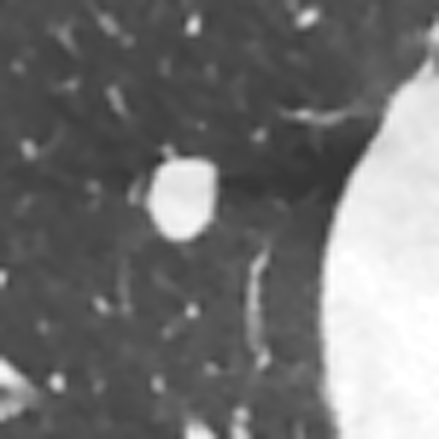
CT of the chest, enlarged transverse slice, lung window settings.
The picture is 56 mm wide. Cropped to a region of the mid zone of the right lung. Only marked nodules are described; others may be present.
{"findings": "A solid nodule is seen in the mid zone of the right lung, surrounded by aerated lung; it measures about 10 by 9 mm on this slice."}